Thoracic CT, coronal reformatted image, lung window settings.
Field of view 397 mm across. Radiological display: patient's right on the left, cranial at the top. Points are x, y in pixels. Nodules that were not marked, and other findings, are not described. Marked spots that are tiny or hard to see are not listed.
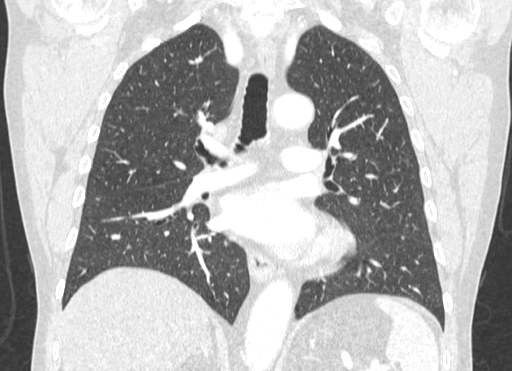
- Findings: A nodule is seen in the right lower zone; it measures about 0.3 x 0.3 cm on this plane.
- Position: (129, 246).